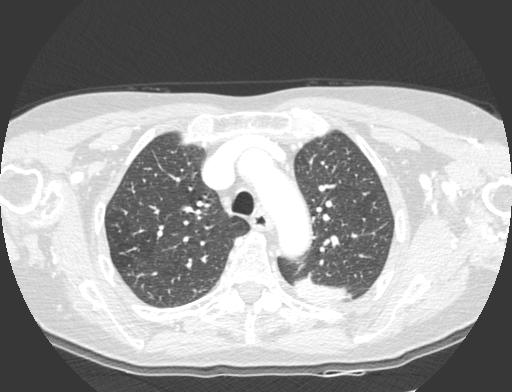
CT of the lungs with intravenous contrast, transverse slice, lung window (level -600, width 1500 HU).
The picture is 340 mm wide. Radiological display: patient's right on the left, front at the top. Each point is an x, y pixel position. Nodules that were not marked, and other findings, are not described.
On this image: Solid mass in the upper zone of the left lung, posteriorly, about 3.5 x 1.6 cm. It lies at (324, 295).